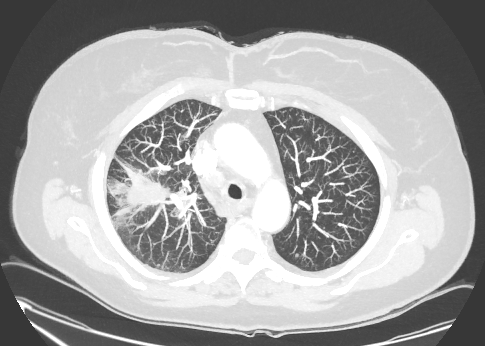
Thoracic CT with intravenous contrast, axial MIP over 11 mm, lung window.
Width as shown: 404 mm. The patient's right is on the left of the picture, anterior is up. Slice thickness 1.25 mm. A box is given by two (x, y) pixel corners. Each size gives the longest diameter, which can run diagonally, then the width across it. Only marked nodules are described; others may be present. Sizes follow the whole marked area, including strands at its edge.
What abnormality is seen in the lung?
There is an irregular solid lung mass in the upper zone of the right lung, measuring about 5.5 x 3.6 cm.
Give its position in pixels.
It lies within (123, 166)-(172, 226).